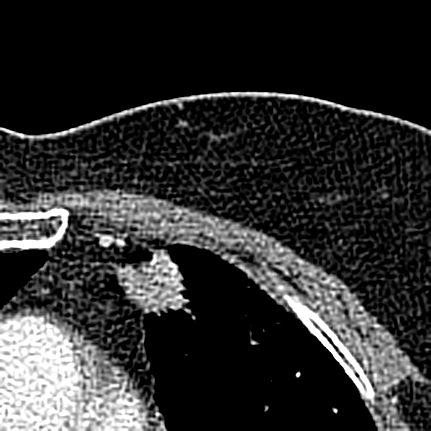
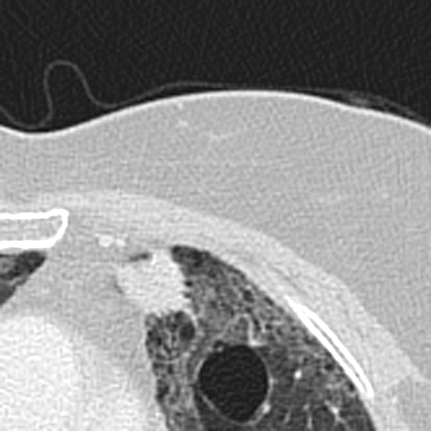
Chest CT, one nodule in several planes.
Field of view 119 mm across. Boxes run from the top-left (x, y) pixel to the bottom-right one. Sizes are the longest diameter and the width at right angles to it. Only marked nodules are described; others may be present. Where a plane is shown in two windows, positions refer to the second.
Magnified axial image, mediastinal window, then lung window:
There is a solid nodule in the lung, measuring about 24 by 18 mm. It is dense throughout, with no ground-glass part. It is of soft-tissue attenuation, about 60 HU. Location on the image: (117, 249) to (191, 316).
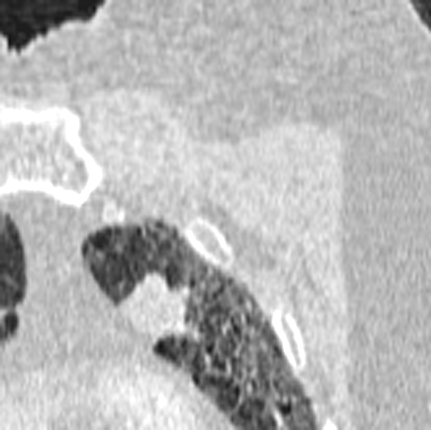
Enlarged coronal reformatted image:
It measures about 20 by 19 mm on this plane. Position: (123, 275) to (191, 339).
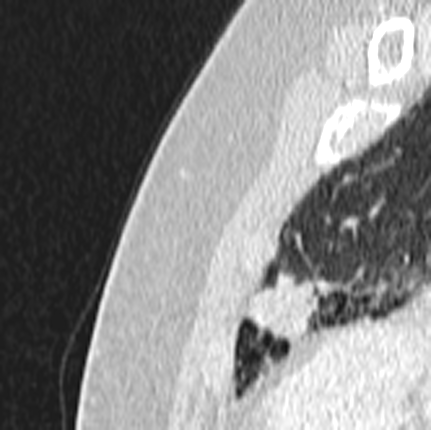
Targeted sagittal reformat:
It measures about 22 by 18 mm on this plane. Location on the image: (247, 275) to (321, 339).
Impression: Solid nodule in the lung. It has a volume of about 3.1 mL and a craniocaudal extent of 18 mm.